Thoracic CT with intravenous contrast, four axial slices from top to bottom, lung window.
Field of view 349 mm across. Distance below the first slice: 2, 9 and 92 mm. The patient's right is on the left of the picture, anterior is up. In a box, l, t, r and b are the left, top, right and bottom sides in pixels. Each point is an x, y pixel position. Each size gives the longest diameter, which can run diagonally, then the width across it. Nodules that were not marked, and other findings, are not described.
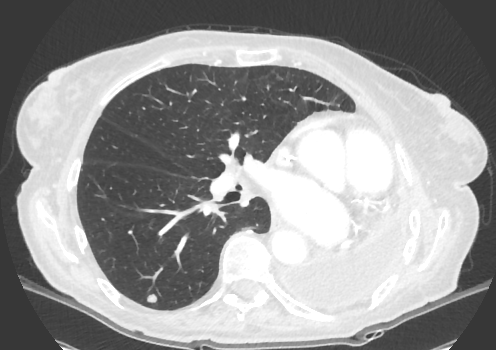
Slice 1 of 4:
A solid nodule is seen in the right lung, posterior, peripheral; it measures about 6 mm on this slice. It is of uniform soft-tissue density and hides the vessels within it. Its bounding box is l=148, t=295, r=155, b=301.
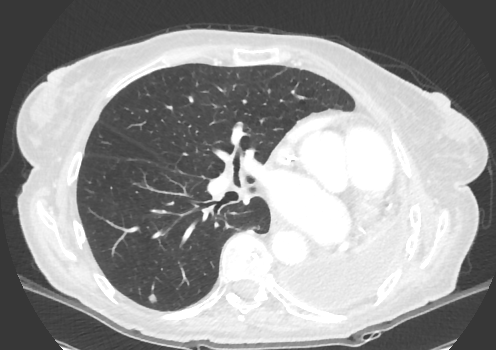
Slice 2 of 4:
Solid nodule in the right lung, posteriorly, close to the pleura, about 6 mm. It lies within l=149, t=295, r=157, b=302.
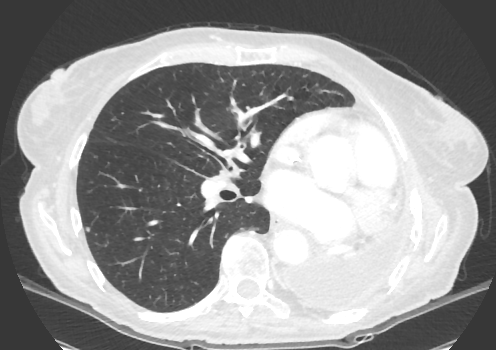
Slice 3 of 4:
There is a nodule in the right lung, measuring about 4 mm. Location on the image: (88, 228).
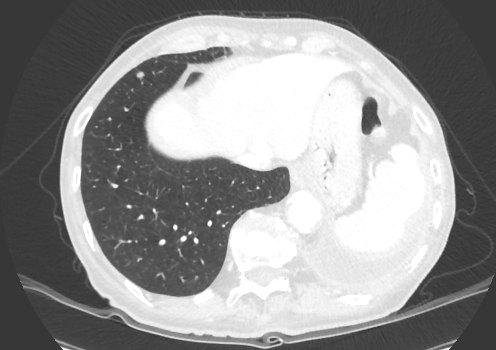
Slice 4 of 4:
A solid nodule is seen in the right lung, anterior; it measures about 5 mm on this slice. Location on the image: l=138, t=72, r=144, b=79.
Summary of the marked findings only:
Multiple pulmonary nodules in the right lung.